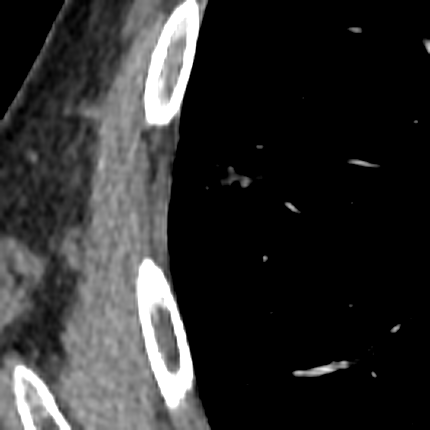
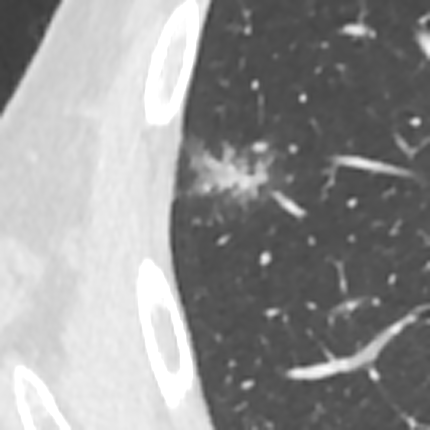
CT of the chest, targeted transverse slice, mediastinal window, then lung window.
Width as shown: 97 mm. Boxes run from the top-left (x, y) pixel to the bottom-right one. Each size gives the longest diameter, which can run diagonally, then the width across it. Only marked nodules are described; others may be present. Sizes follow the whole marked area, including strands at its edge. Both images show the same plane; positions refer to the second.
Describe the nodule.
There is an irregular nodule or cluster of touching nodules in the lung, subpleural, measuring about 19 by 14 mm.
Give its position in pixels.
Location on the image: (191, 145) to (273, 199).